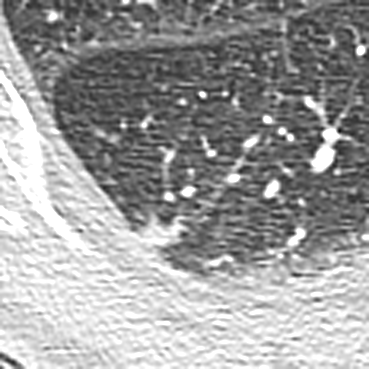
CT of the chest, targeted transverse slice, lung window.
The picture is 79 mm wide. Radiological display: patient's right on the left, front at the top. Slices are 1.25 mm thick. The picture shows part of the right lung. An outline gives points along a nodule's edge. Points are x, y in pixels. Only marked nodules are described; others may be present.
Description: Solid nodule in the right lung, about 1.0 x 0.6 cm. It is larger on the slices below. Its edge follows 177,221 150,223 135,233 137,240 151,250 163,250 177,242.